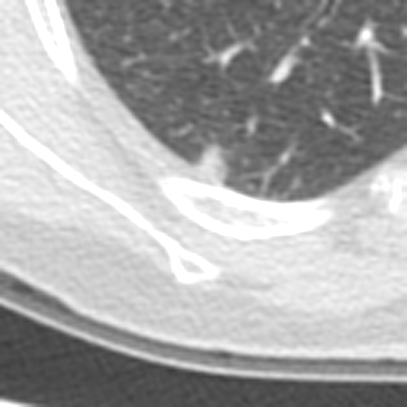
Thoracic CT, series of eight magnified axial images, cranial to caudal, lung window settings.
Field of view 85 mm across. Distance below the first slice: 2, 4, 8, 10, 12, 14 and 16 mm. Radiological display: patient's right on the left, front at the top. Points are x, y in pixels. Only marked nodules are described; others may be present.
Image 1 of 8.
A solid nodule is seen in the lung; it measures about 9 by 7 mm on this slice. This slice passes near its upper edge. It lies at (213, 160).
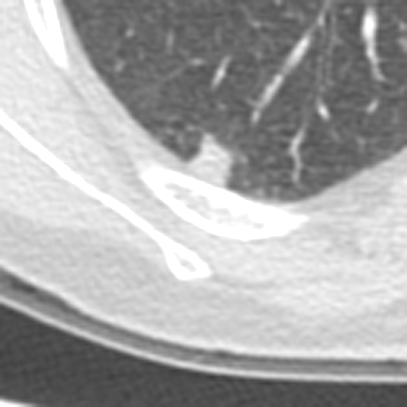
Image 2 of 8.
There is a solid nodule in the lung, measuring about 11 by 10 mm. It is larger on the slices below.
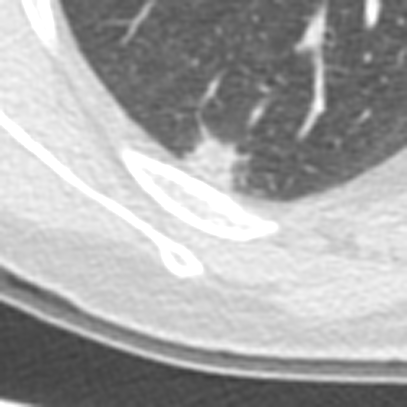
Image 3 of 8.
There is a solid nodule in the lung, measuring about 12 by 11 mm.
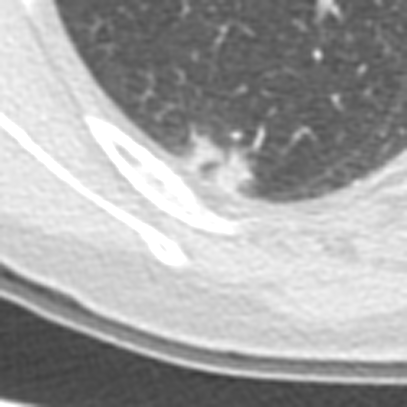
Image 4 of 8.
Solid nodule in the lung, abutting the pleura, about 16 by 10 mm. It is dense throughout, with no ground-glass part.
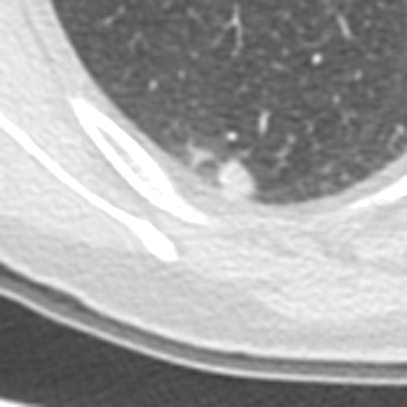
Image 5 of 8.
There is a solid nodule in the lung, measuring about 10 by 7 mm. It is larger on the slices above.
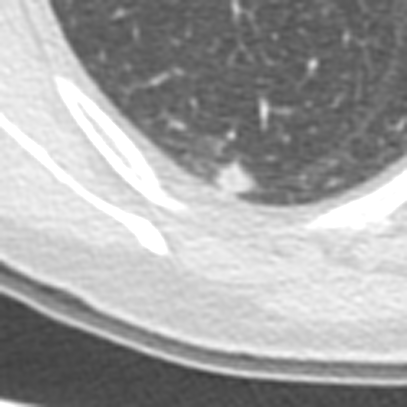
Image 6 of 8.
Solid nodule in the lung, about 9 mm. It is larger on the slices above. Position: (236, 178).
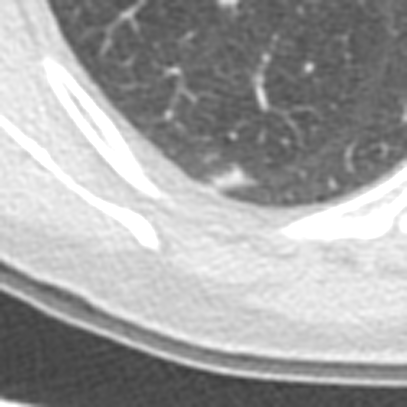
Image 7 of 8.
There is a solid nodule in the lung, measuring about 10 by 6 mm. It is larger on the slices above.
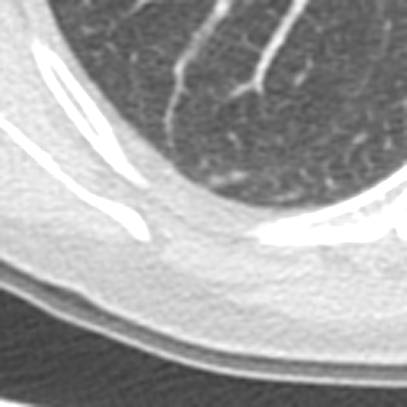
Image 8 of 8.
There is a solid nodule in the lung, measuring about 8 by 3 mm. It is larger on the slices above. Position: (217, 181).
Conclusion: Solid nodule in the lung, up to 16 mm on these images.